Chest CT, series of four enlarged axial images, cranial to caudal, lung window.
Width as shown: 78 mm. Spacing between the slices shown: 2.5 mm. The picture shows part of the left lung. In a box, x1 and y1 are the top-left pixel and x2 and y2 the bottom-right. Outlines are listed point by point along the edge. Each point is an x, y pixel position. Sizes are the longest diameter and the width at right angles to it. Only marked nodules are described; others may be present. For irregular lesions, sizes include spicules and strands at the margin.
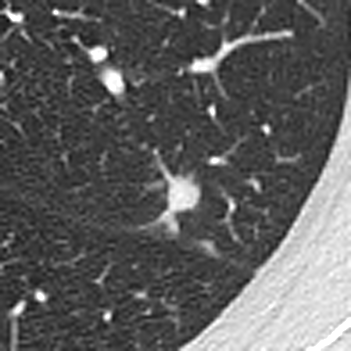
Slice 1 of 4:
A solid pulmonary nodule is seen in the left lung; it measures about 13 by 8 mm on this slice. Its bounding box is x1=161 y1=176 x2=200 y2=235.
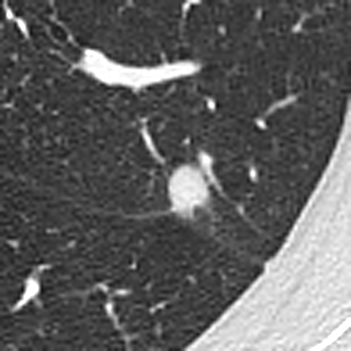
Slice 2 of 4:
An ovoid solid pulmonary nodule is seen in the left lung; it measures about 13 by 9 mm on this slice. It is of uniform soft-tissue density and hides the vessels within it. Position: x1=172 y1=165 x2=210 y2=223.
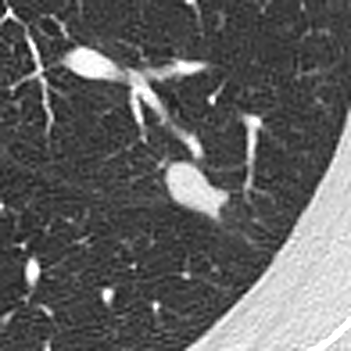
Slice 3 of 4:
There is a solid pulmonary nodule in the left lung, measuring about 16 by 10 mm. Its bounding box is x1=168 y1=165 x2=228 y2=221.
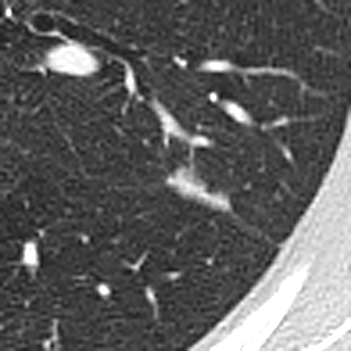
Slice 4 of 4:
This slice shows a solid pulmonary nodule of about 16 by 6 mm in the left lung. Its outline runs through 165,181 205,210 232,208 230,197 212,193 184,172 174,172 174,177.
Summary: Solid pulmonary nodule in the left lung. It measures 16 by 10 mm on its widest slice and 10 mm from top to bottom, volume about 750 mm³.